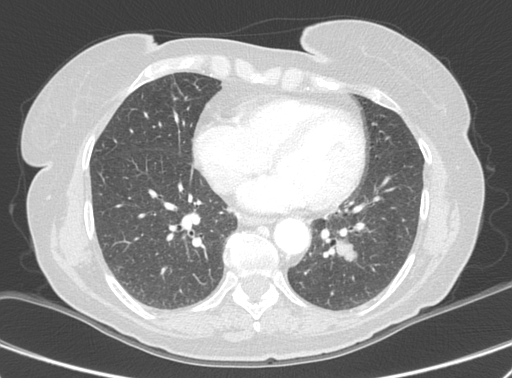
CT of the chest, transverse slice, lung window.
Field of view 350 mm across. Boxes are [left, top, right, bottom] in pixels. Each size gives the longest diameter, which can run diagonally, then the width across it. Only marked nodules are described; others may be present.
- Findings: This slice shows a solid nodule of about 1.7 x 1.1 cm in the left lung, posterior.
- Position: Its bounding box is [337, 241, 355, 261].